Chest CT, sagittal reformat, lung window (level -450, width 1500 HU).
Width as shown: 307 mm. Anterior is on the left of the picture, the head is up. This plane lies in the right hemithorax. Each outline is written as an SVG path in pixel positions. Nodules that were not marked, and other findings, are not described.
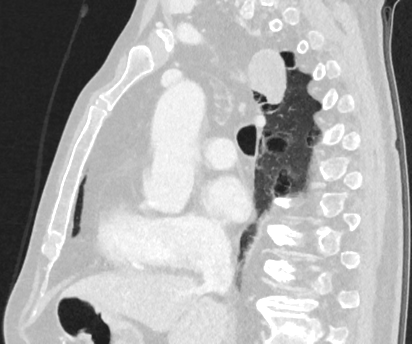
Description: There is a solid lung mass in the right upper lung, measuring about 44 x 29 mm. It is dense throughout, with no ground-glass part. Outline: M262 48L253 55V59L249 65L250 70L248 77L250 78V87L264 93L269 98L270 104H278L283 96L286 79L284 64L277 50Z.
IMPRESSION: Solid lung mass in the upper zone of the right lung, 44 mm. A lung mass over 3 cm is treated as cancer until proven otherwise and usually needs PET/CT and tissue sampling.